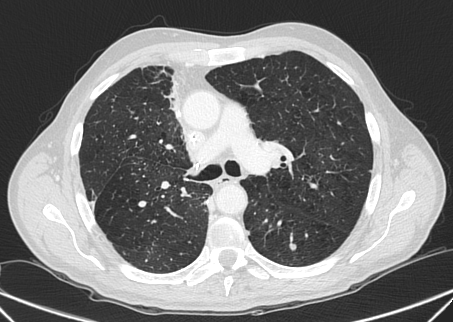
Chest CT with intravenous contrast, whole-chest slice followed by magnified views.
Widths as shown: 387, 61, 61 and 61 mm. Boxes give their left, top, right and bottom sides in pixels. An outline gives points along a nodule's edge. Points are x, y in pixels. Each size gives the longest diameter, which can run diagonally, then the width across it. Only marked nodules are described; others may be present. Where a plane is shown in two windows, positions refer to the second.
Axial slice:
This slice shows a solid nodule of about 8 x 6 mm in the left lung, posteriorly. It lies within left=289, top=244, right=297, bottom=250.
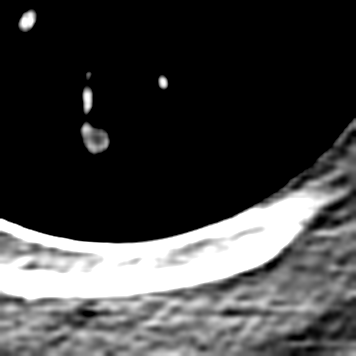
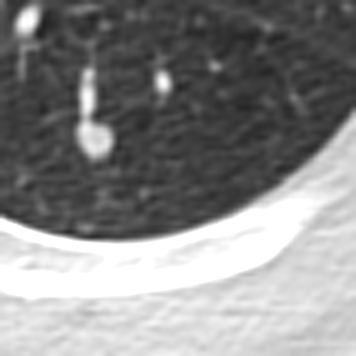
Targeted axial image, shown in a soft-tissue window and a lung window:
Solid nodule in the left lung, about 8 x 6 mm. Its edge follows (76, 132) (76, 148) (92, 159) (107, 159) (119, 147) (118, 136) (108, 126) (85, 125).
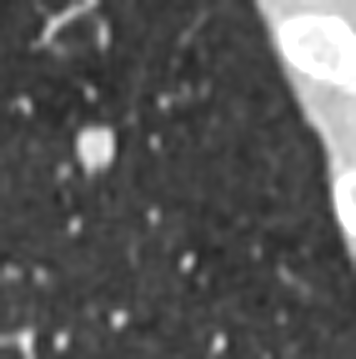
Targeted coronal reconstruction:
There is a solid nodule in the left lung, measuring about 8 mm. Its edge follows (84, 130) (80, 156) (93, 169) (111, 169) (115, 132).
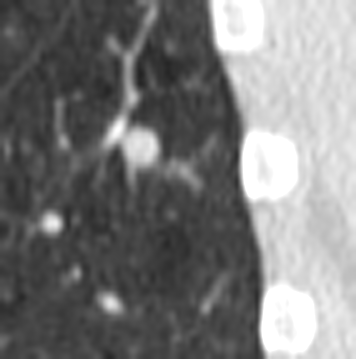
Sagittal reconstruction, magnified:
This plane shows a round solid nodule of about 8 mm in the left lung. Its edge follows (129, 130) (125, 147) (132, 168) (158, 169) (158, 132).
Summary: Solid nodule in the left lung. It measures 8 x 6 mm on its widest slice and 7 mm from top to bottom, volume about 210 mm³.